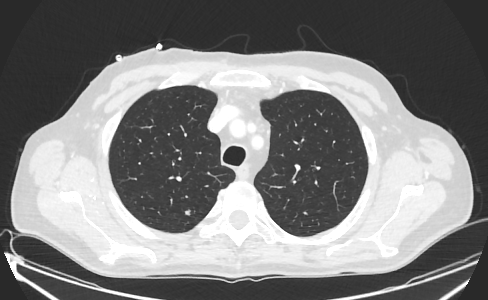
Chest CT, contrast-enhanced, axial image, lung window (level -550, width 1400 HU).
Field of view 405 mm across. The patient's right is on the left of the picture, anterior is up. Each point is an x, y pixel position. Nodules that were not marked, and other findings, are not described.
A nodule is seen in the right upper zone, posteriorly; it measures about 5 mm on this slice. It lies at (188, 213).